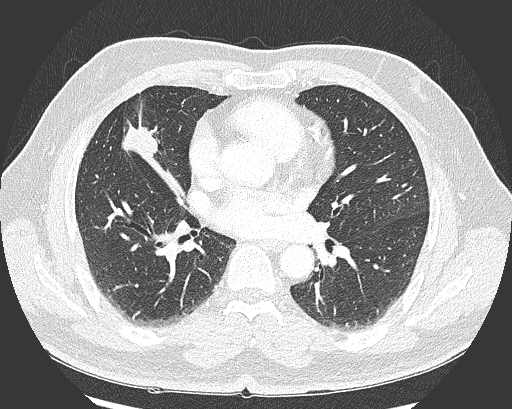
CT of the lungs with intravenous contrast, axial slice, lung window settings.
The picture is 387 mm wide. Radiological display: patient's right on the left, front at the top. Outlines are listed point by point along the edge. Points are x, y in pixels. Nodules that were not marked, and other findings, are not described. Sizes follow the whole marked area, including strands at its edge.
On this image: A solid mass is seen in the right mid lung; it measures about 66 x 25 mm on this slice. Its outline runs through 129,124 130,128 122,143 124,149 136,148 178,196 165,178 166,173 150,157 157,150 156,142 150,136 152,132 140,126 136,130.